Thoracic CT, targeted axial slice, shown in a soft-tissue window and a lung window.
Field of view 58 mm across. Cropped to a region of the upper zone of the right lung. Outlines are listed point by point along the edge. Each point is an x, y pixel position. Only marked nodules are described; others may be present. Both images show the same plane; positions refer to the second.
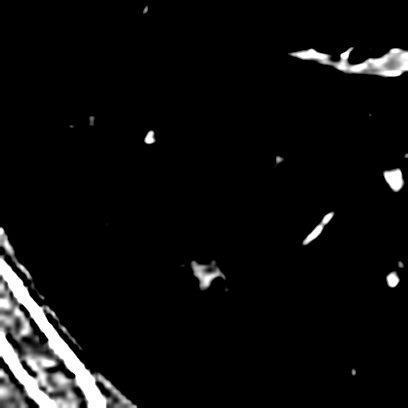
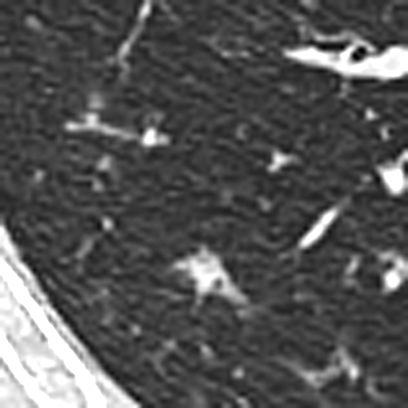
- Findings: Pulmonary nodule in the right upper lung, away from the chest wall, about 9 mm.
- Position: Its outline runs through (195, 253) (177, 264) (176, 276) (205, 312) (231, 291) (231, 281) (217, 261).
- Impression: Right upper lung: pulmonary nodule, mean diameter 8 mm.